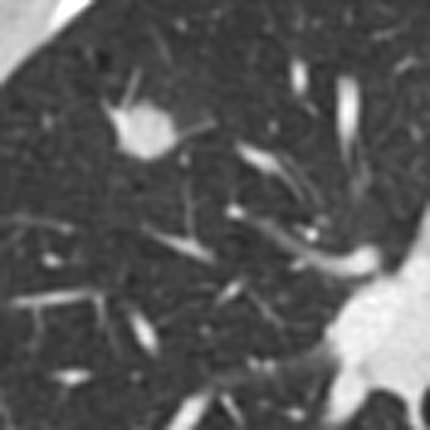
CT of the lungs, six enlarged axial slices from top to bottom, lung window settings.
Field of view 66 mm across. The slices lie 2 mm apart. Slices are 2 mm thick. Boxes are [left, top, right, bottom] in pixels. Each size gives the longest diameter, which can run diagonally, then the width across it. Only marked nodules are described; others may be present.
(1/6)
Solid nodule in the lung, about 1.0 x 0.8 cm. Position: [117, 109, 175, 160].
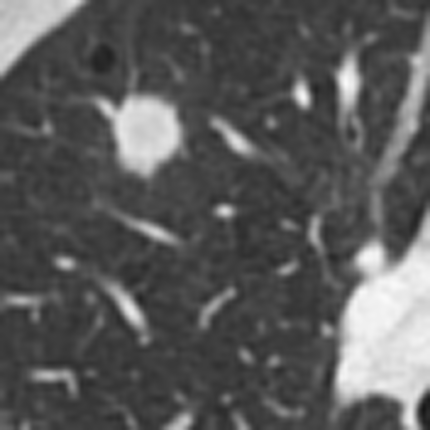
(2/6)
This slice shows a solid nodule of about 1.2 x 1.0 cm in the lung, surrounded by aerated lung. Position: [113, 98, 185, 175].
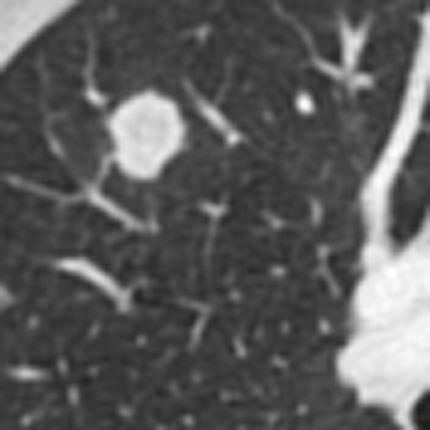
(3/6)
Solid nodule in the lung, away from the chest wall, about 1.4 x 1.2 cm. It is dense throughout, with no ground-glass part. Location on the image: [109, 98, 190, 184].
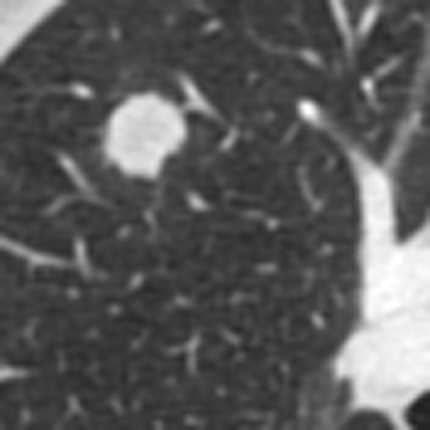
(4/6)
There is a solid nodule in the lung, surrounded by aerated lung, measuring about 1.4 x 1.2 cm. It lies within [108, 103, 190, 180].
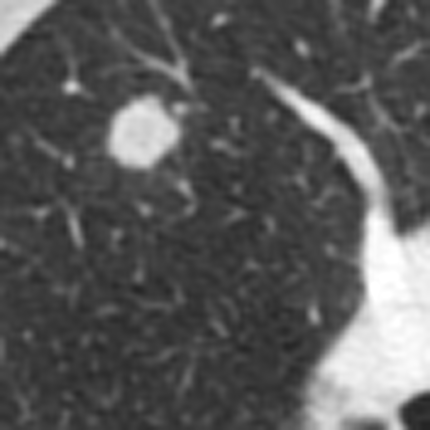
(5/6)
Solid nodule in the lung, surrounded by aerated lung, about 1.3 x 1.1 cm. Position: [104, 93, 180, 170].
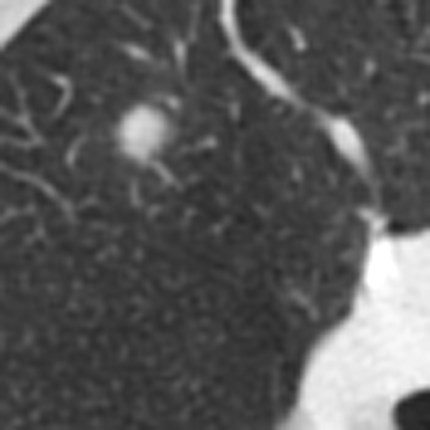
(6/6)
Solid nodule in the lung, about 0.9 x 0.8 cm. It is larger on the slices above. It lies within [122, 109, 175, 165].
Impression: Solid nodule in the lung. It has a volume of about 1.1 mL and a craniocaudal extent of 13 mm.